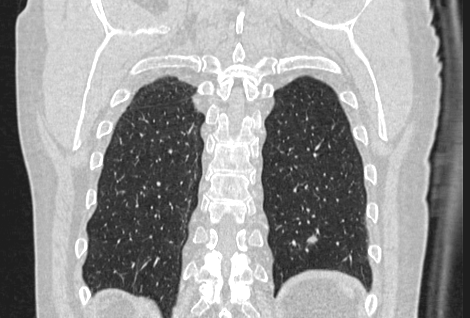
CT of the chest, contrast-enhanced, coronal reformatted image, lung window (level -450, width 1500 HU).
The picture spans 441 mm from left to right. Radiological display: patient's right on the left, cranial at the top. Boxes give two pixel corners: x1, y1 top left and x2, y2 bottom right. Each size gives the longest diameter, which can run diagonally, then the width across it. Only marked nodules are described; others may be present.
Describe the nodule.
A solid nodule is seen in the left basal zone; it measures about 10 by 7 mm on this plane.
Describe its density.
It is dense throughout, with no ground-glass part.
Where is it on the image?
Its bounding box is x1=307 y1=235 x2=317 y2=241.